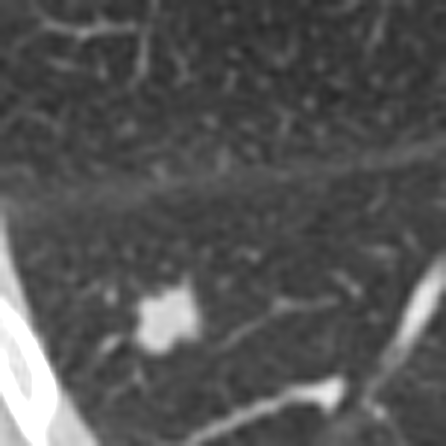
CT of the lungs, enlarged axial slice, lung window.
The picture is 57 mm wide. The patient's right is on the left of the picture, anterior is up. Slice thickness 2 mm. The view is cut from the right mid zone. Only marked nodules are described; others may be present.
On this image: A rounded solid nodule is seen in the right mid zone, close to the pleura; it measures about 1.0 x 0.9 cm on this slice.